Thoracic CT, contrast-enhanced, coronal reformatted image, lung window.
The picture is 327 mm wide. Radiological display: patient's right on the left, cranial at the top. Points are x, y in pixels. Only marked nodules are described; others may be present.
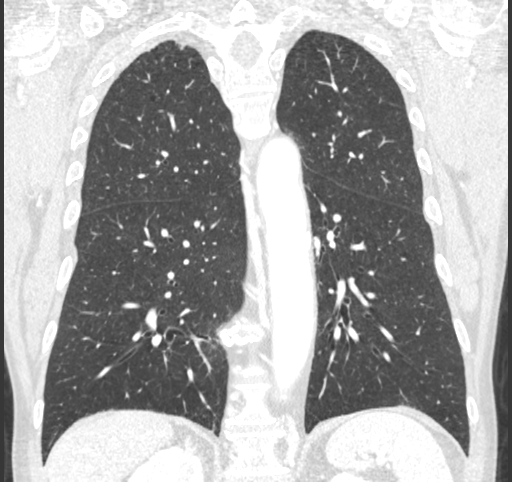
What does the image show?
This plane shows a nodule of about 0.4 x 0.2 cm in the right upper lobe.
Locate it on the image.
Position: (182, 47).